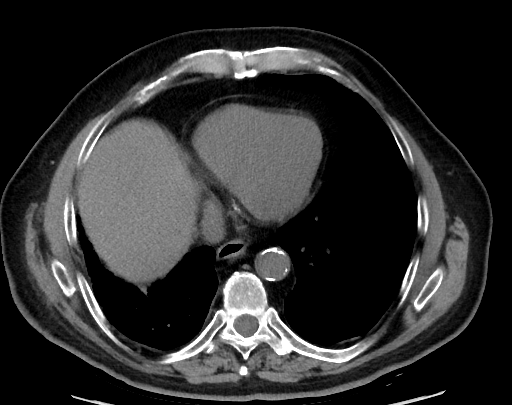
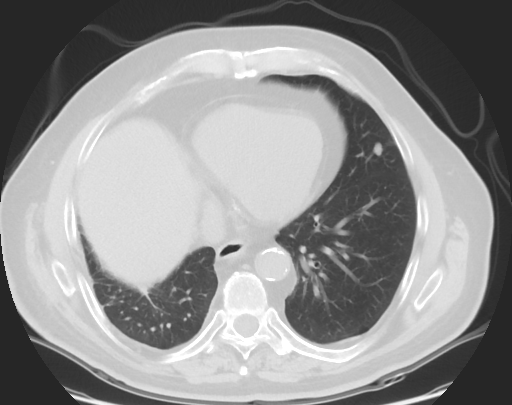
Thoracic CT, axial image, shown in a soft-tissue window and a lung window.
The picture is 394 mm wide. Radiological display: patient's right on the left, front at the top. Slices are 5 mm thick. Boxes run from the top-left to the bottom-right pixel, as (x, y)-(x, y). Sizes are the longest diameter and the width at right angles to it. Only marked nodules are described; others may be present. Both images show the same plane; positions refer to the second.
Findings: Ovoid pulmonary nodule in the left lower zone, anterior, peripheral, about 1.1 x 0.7 cm. Position: (374, 143)-(382, 156).
Summary: Lower zone of the left lung: pulmonary nodule, 1.1 cm.